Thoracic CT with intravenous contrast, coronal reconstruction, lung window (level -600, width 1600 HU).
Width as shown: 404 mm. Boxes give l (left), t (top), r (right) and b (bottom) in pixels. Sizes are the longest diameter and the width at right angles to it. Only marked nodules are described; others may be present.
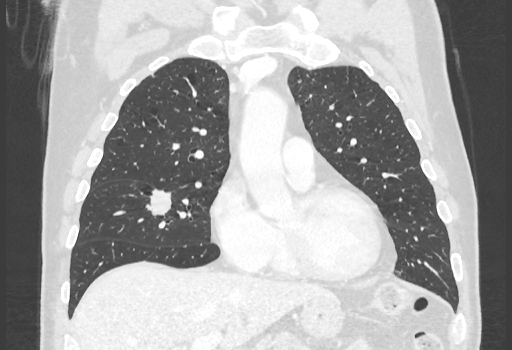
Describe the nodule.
This plane shows a solid mass of about 22 x 19 mm in the right lung.
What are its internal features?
It is dense throughout, with no ground-glass part.
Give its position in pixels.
Its bounding box is l=150, t=189, r=171, b=215.